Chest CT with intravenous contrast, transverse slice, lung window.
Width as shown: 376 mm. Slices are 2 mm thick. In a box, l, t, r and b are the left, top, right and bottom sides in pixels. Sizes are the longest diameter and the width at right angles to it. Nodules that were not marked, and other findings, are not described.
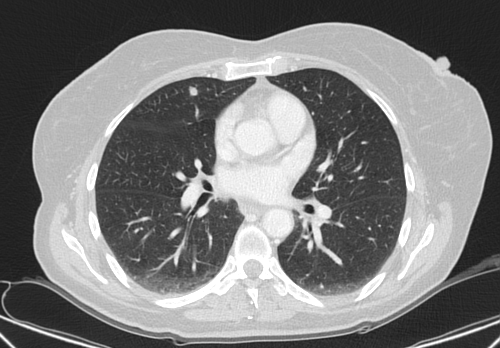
Lung nodule in the right lung, anterior, close to the pleura, about 0.8 x 0.5 cm. Position: l=190, t=86, r=197, b=95.